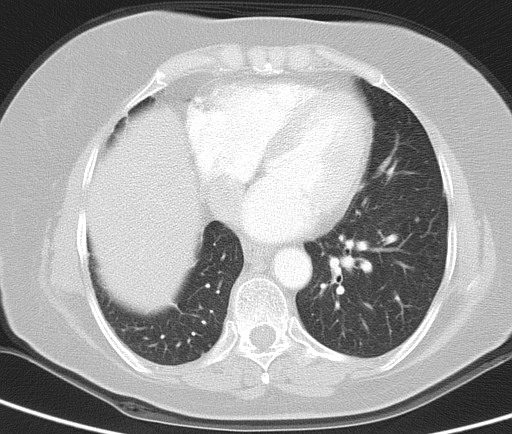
Thoracic CT, contrast-enhanced, axial slice, lung window (level -450, width 1500 HU).
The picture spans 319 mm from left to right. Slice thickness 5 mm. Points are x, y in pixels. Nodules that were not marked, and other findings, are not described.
On this image: A nodule is seen in the lower zone of the left lung, away from the chest wall; it measures about 4 mm on this slice. It lies at (417, 219).
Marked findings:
Lower zone of the left lung: nodule, 4 mm in average diameter.